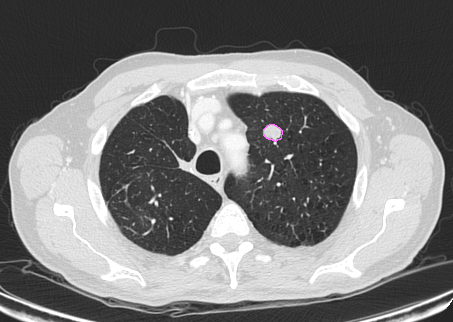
Thoracic CT, axial image, lung window (level -500, width 1500 HU).
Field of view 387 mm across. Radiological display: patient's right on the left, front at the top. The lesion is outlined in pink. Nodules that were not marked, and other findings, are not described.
{"findings": "A solid nodule is seen in the left upper lobe, anterior, surrounded by aerated lung; it measures about 15 x 12 mm on this slice."}